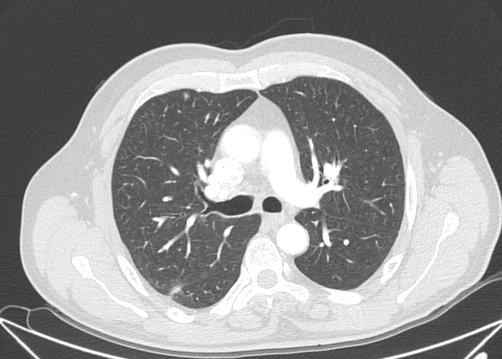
Chest CT, contrast-enhanced, transverse slice, lung window.
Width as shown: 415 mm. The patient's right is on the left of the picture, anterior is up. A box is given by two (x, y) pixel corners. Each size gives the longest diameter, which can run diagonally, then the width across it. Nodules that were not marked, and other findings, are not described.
There are two pulmonary nodules on this slice. (1) 1.2 x 0.6 cm solid pulmonary nodule in the right mid zone, posteriorly, within (170, 286)-(181, 294). (2) 0.6 x 0.4 cm pulmonary nodule in the right lung, anteriorly, within (183, 92)-(189, 97).